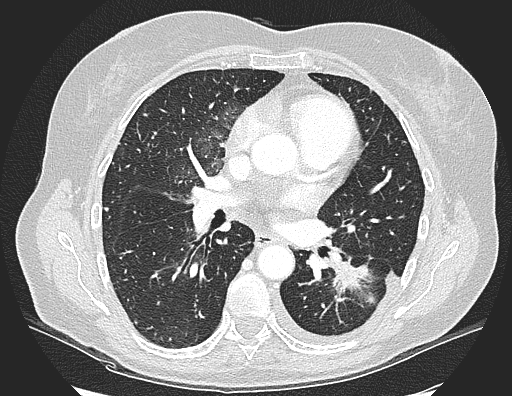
CT of the chest, whole-chest slice followed by magnified views.
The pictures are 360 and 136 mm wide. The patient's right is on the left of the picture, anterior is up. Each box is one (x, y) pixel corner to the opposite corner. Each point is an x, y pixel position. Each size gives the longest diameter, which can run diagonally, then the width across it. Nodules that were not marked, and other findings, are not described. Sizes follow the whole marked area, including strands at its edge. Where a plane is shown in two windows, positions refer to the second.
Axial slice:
This slice shows at least two lesions. (1) 4 mm lung nodule, in contact with the chest wall pleura, at (107, 209). (2) 34 x 24 mm irregular mass or group of merging nodules in the left mid zone, posterior, within (328, 260) to (367, 292).
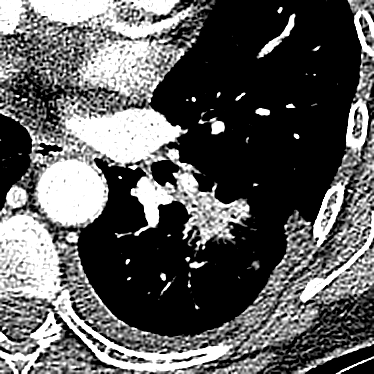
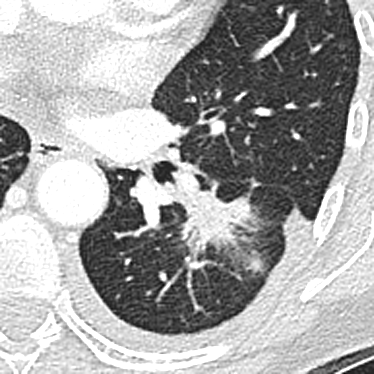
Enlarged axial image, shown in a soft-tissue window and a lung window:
This slice shows an irregular mass or group of merging nodules of about 34 x 24 mm in the left mid lung. Position: (172, 188) to (249, 251).
Summary: These slices show multiple lesions.